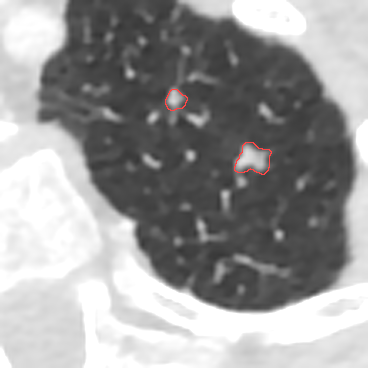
Thoracic CT, enlarged axial slice, lung window (level -500, width 1500 HU).
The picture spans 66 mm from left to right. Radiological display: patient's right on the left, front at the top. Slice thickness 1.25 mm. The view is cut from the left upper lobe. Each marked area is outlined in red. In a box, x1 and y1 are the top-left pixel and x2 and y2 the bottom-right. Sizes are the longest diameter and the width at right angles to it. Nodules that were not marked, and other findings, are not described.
There are two pulmonary nodules on this slice. (1) 0.3 x 0.3 cm subsolid nodule in the left upper lobe, within x1=167 y1=91 x2=185 y2=108. (2) 0.7 x 0.6 cm nodule in the left lung, within x1=236 y1=144 x2=269 y2=172.